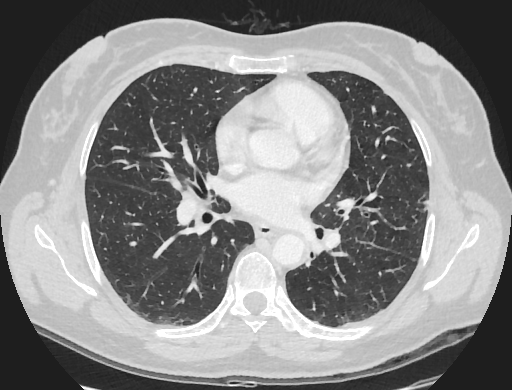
Thoracic CT, series of four axial images, cranial to caudal, lung window (level -450, width 1500 HU).
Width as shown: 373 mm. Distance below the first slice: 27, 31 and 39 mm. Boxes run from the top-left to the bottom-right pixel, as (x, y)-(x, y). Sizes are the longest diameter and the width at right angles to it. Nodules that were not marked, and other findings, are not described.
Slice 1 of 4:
No nodule is recorded at this level.
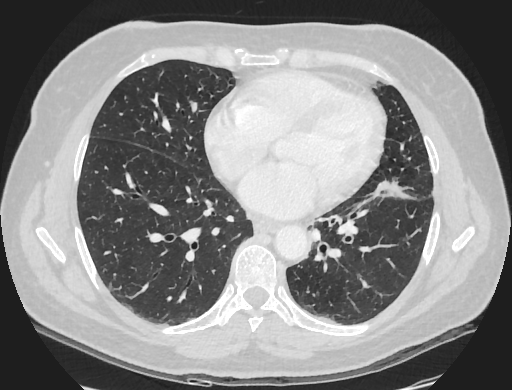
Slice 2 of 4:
Irregular solid lung nodule in the left lower lung, about 30 x 15 mm. Its bounding box is (375, 179)-(415, 199).
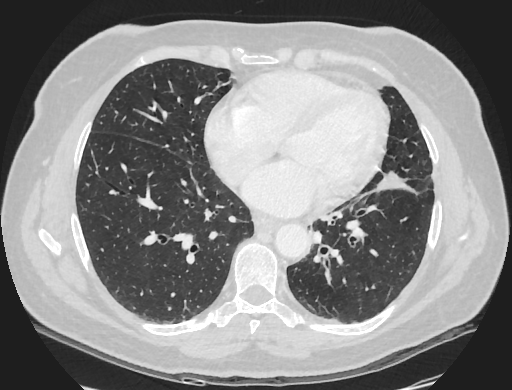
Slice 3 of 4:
Solid lung nodule in the left lower lung, about 27 x 16 mm. It lies within (377, 171)-(414, 191).
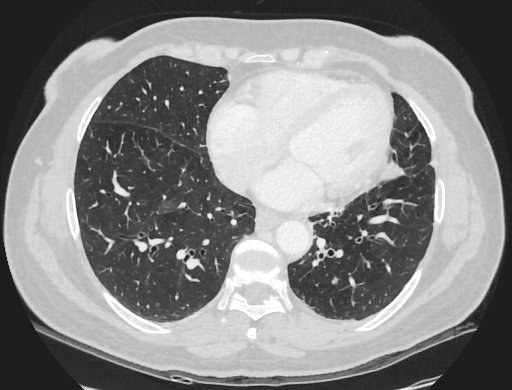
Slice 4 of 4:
A solid lung nodule is seen in the lower zone of the left lung; it measures about 21 x 14 mm on this slice. Its bounding box is (379, 161)-(405, 181).
Summary: Solid lung nodule in the left lower lung, up to 30 mm on these images.